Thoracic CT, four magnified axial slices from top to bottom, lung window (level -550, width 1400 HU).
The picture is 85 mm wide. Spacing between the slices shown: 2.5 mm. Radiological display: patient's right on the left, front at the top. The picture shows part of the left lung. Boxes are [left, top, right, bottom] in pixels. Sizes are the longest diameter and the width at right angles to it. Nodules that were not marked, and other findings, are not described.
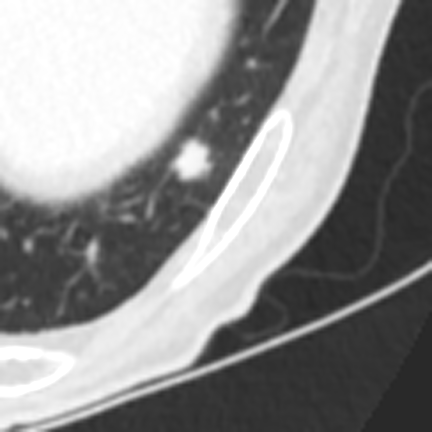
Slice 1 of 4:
There is a solid nodule in the left lung, measuring about 0.9 x 0.8 cm. It is dense throughout, with no ground-glass part. Its bounding box is [170, 139, 214, 180].
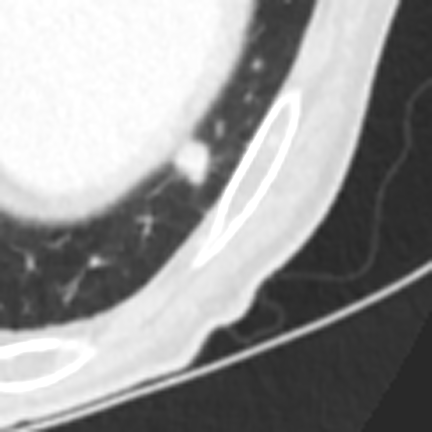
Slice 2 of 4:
A solid nodule is seen in the left lung; it measures about 0.9 x 0.7 cm on this slice. Its bounding box is [175, 142, 208, 187].
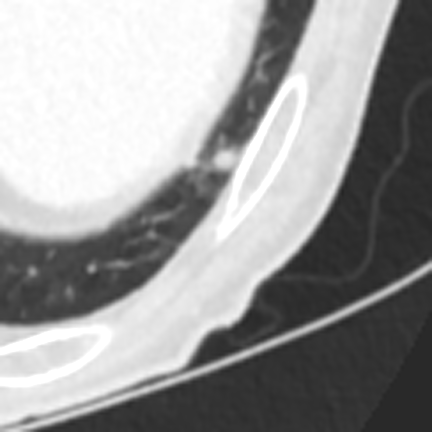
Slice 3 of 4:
There is a solid nodule in the left lung, measuring about 0.4 x 0.4 cm. It is larger on the slices above. Location on the image: [216, 154, 236, 171].
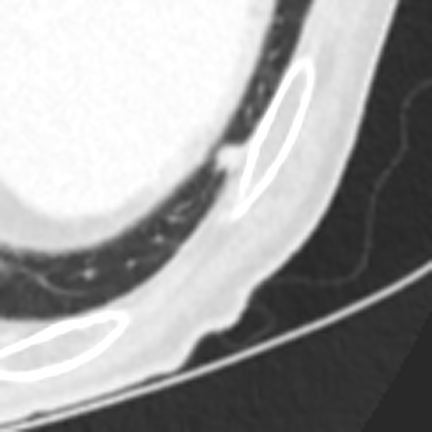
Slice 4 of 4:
Solid nodule in the left lung, about 0.6 x 0.3 cm. This slice passes near its lower edge. It lies within [220, 149, 243, 171].
Conclusion: Solid nodule in the left lung. It measures 0.9 x 0.7 cm on its widest slice and 12 mm from top to bottom, volume about 410 mm³.